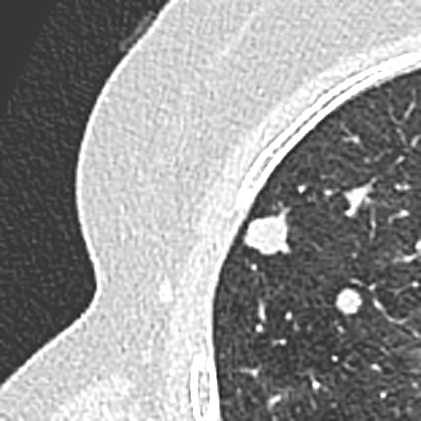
CT of the chest, transverse slice, magnified, lung window.
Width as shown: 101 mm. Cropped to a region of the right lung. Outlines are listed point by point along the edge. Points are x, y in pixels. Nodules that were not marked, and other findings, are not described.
Description: This slice shows two pulmonary nodules. (1) 12 by 11 mm solid lung nodule in the right lung, peripheral, outline (285, 212) (257, 219) (246, 233) (246, 244) (262, 255) (290, 252). (2) 6 mm lung nodule in the right lung, away from the chest wall, outline (346, 291) (340, 295) (338, 306) (344, 315) (352, 317) (360, 312) (363, 300) (359, 294).
Summary: Multiple pulmonary nodules, up to 12 mm here.